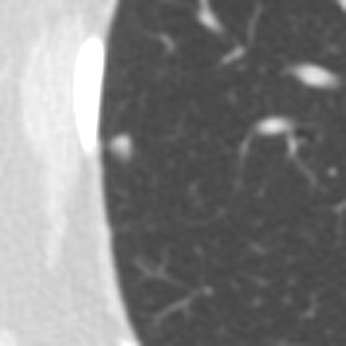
CT of the chest, targeted axial image, lung window settings.
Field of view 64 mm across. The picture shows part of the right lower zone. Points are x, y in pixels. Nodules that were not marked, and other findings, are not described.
There is a nodule in the right lower lung, peripheral, measuring about 5 mm. Position: (123, 150).